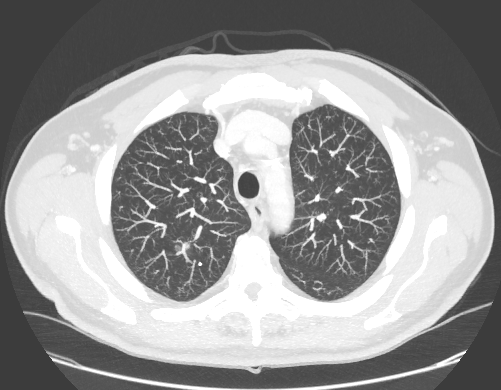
Chest CT, contrast-enhanced, axial maximum intensity projection, 11 mm slab, lung window (level -600, width 1600 HU).
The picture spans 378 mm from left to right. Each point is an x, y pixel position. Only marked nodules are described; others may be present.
Findings: There is a pulmonary nodule in the right upper lung, measuring about 1.4 x 1.1 cm. It lies at (184, 249).
IMPRESSION: Upper zone of the right lung: pulmonary nodule, 1.4 cm.